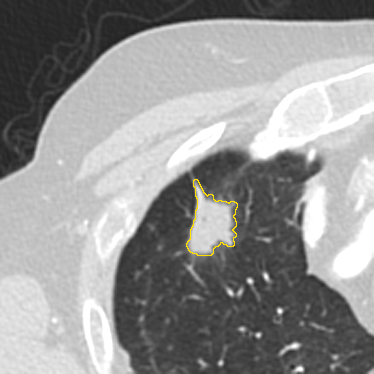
Chest CT, axial slice, magnified, lung window settings.
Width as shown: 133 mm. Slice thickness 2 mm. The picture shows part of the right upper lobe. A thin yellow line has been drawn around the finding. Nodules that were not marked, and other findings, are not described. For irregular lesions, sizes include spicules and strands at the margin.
Solid lung nodule in the right upper lobe, peripheral, about 26 by 20 mm.